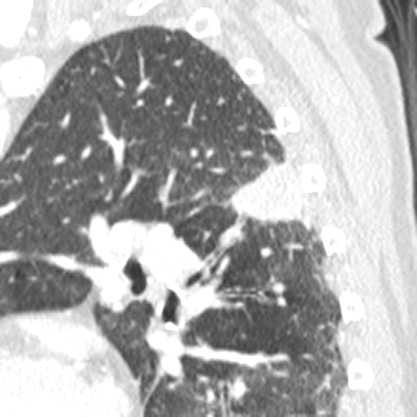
Thoracic CT, sagittal reformatted image, magnified, lung window (level -600, width 1500 HU).
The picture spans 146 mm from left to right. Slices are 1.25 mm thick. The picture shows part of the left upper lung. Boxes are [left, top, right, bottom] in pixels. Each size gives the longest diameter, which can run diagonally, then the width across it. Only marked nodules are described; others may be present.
A solid nodule is seen in the upper zone of the left lung; it measures about 2.8 x 2.2 cm on this plane. It is dense throughout, with no ground-glass part. Location on the image: [231, 163, 310, 222].